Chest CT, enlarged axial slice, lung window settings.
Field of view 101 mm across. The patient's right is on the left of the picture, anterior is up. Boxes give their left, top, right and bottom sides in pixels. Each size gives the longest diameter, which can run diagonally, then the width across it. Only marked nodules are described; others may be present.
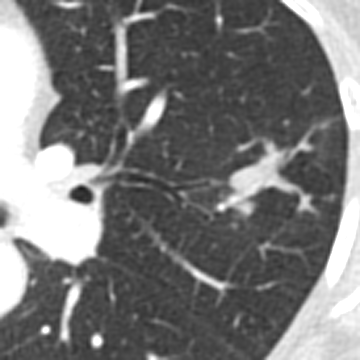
FINDINGS: This slice shows a solid nodule of about 14 by 7 mm in the lung. It is larger on the slices above. Position: left=231, top=163, right=278, bottom=191.